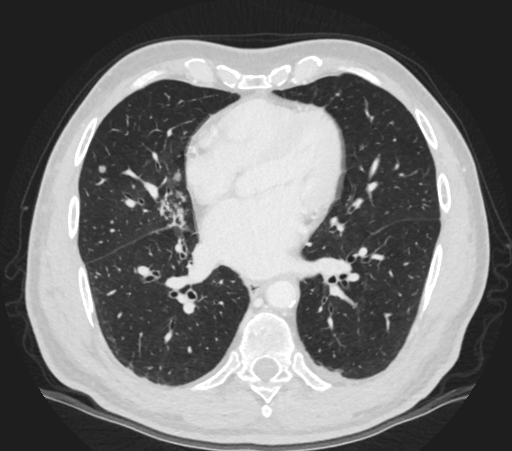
Thoracic CT, axial image, lung window (level -450, width 1500 HU).
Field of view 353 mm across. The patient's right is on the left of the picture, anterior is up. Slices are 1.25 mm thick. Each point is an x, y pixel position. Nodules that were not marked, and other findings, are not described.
FINDINGS: Two nodules are seen on this slice. (1) 5 mm nodule in the lower zone of the right lung, anterior, at (102, 169). (2) 6 mm nodule in the right lower lung, at (178, 176).
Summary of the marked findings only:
Multiple pulmonary nodules in the right lung, up to 6 mm here.